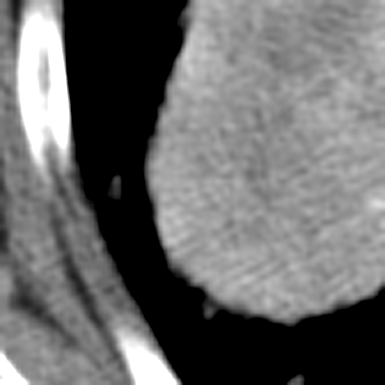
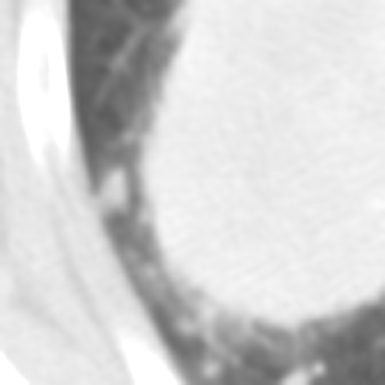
CT of the chest, enlarged axial slice, shown in a soft-tissue window and a lung window.
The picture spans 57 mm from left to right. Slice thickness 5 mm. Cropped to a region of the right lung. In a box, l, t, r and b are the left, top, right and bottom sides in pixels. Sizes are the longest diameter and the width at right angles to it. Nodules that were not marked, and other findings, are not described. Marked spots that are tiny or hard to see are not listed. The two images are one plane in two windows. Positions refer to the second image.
Findings: Solid lung nodule in the right lung, about 0.8 x 0.4 cm. It lies within l=105, t=165, r=127, b=219.
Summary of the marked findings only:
0.8 cm solid lung nodule in the right lung.